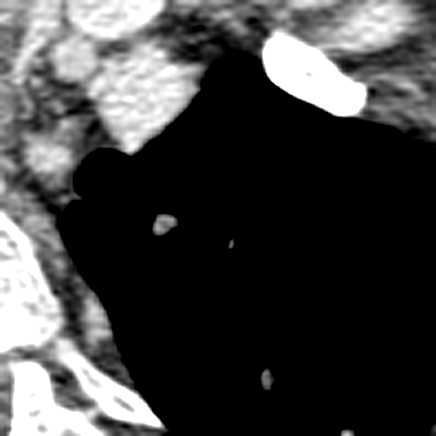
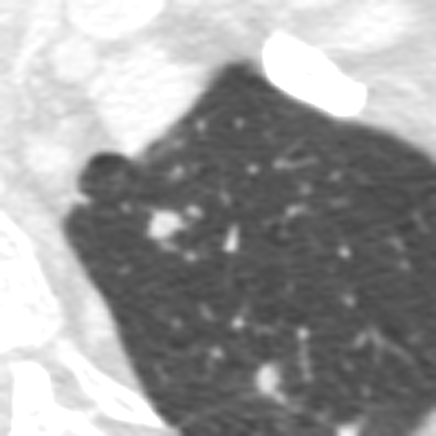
CT of the chest, magnified axial image, mediastinal window, then lung window.
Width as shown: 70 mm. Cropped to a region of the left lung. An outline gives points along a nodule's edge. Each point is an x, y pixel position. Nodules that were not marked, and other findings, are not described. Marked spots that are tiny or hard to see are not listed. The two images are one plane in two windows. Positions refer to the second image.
Description: At least two nodules are seen on this slice. (1) 6 mm nodule in the left lung, outline 161,207 150,222 150,235 169,241 183,232 184,223 178,212. (2) 5 mm solid nodule in the left lung, outline 262,366 255,386 270,395 280,386 281,373 275,366.
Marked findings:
Multiple pulmonary nodules, up to 6 mm here.